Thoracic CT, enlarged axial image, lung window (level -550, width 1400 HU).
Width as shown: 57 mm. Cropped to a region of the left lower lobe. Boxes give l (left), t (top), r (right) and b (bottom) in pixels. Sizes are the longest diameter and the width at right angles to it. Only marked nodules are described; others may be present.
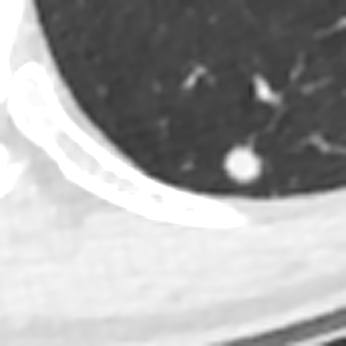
Pulmonary nodule in the left lower lobe, subpleural, about 6 mm. It lies within l=230, t=153, r=260, b=180.